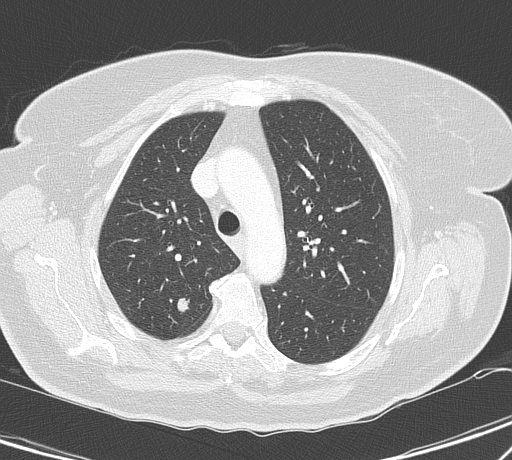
CT of the lungs, contrast-enhanced, transverse slice, lung window.
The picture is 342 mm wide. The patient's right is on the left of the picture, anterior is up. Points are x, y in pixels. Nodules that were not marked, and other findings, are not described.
{"findings": "There is a solid pulmonary nodule in the right upper lung, posteriorly, measuring about 1.1 x 0.8 cm.", "position": "(183, 305).", "impression": "1.1 cm solid pulmonary nodule in the upper zone of the right lung."}